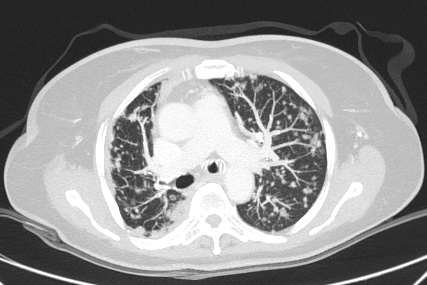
Thoracic CT with intravenous contrast, axial maximum intensity projection, 10 mm slab, lung window (level -450, width 1500 HU).
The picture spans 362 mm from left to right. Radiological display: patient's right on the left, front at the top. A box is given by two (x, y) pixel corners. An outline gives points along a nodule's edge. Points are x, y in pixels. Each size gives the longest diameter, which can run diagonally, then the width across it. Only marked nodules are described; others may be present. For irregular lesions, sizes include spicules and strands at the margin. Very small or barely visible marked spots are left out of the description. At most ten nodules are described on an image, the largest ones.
FINDINGS: Numerous pulmonary nodules are seen on this projection. (1) Cluster of touching nodules or irregular nodule, 14 by 11 mm, in the left lung, anterior, outline (232, 87) (233, 90) (236, 90) (237, 92) (241, 91) (242, 92) (245, 91) (246, 89) (245, 86) (247, 85) (247, 82) (244, 81) (241, 84) (237, 81). (2) 12 by 8 mm irregular nodule or cluster of touching nodules in the mid zone of the left lung, anteriorly, within (248, 72)-(257, 84). (3) Lung nodule, 8 by 6 mm, in the left mid lung, anteriorly, within (256, 83)-(263, 92). (4) Lung nodule, 8 by 6 mm, in the left lung, posterior, within (270, 197)-(279, 203). (5) Cluster of touching nodules or irregular nodule, 16 by 13 mm, in the left lung, outline (271, 173) (278, 176) (282, 180) (282, 183) (287, 182) (284, 180) (286, 178) (283, 176) (285, 173) (285, 168) (283, 166) (281, 167) (280, 174) (278, 169) (276, 169) (275, 174). (6) Lung nodule, 12 by 8 mm, in the mid zone of the left lung, posterior, within (279, 207)-(289, 220). (7) 11 by 5 mm irregular nodule or cluster of touching nodules in the left lung, anteriorly, within (283, 111)-(292, 120). (8) Cluster of touching nodules or irregular nodule, 18 by 12 mm, in the mid zone of the left lung, anteriorly, outline (301, 106) (299, 107) (300, 111) (298, 115) (305, 122) (306, 126) (310, 125) (307, 121) (308, 120) (307, 119) (308, 116) (312, 112) (310, 107) (308, 112) (306, 109). (9) Cluster of touching nodules or irregular nodule, 20 by 12 mm, in the left mid zone, posterior, within (303, 187)-(317, 207). (10) Cluster of touching nodules or irregular nodule, 26 by 24 mm, in the mid zone of the left lung, within (301, 131)-(326, 157).
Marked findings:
Multiple pulmonary nodules in the left lung, up to 26 mm here.